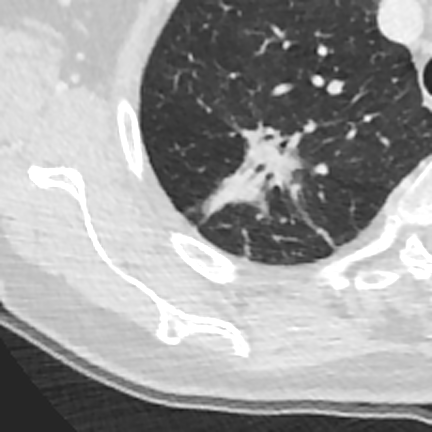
CT of the lungs, targeted axial slice, lung window.
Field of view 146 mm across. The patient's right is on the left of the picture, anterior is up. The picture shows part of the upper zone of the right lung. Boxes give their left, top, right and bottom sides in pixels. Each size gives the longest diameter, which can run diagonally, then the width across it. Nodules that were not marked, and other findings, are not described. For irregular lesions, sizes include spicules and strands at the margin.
- Findings: There is a solid mass in the right upper zone, measuring about 40 by 29 mm.
- Position: left=205, top=122, right=303, bottom=215.